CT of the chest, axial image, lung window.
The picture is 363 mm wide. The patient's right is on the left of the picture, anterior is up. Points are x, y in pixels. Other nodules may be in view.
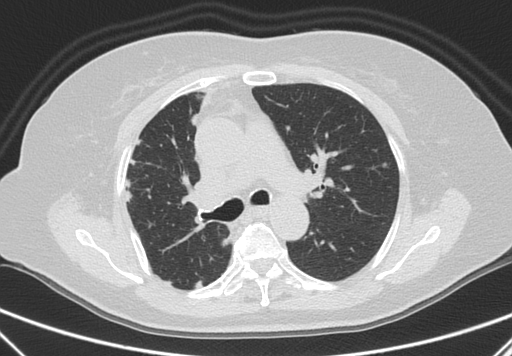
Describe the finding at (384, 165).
Nodule in the left lung, close to the pleura, about 4 mm.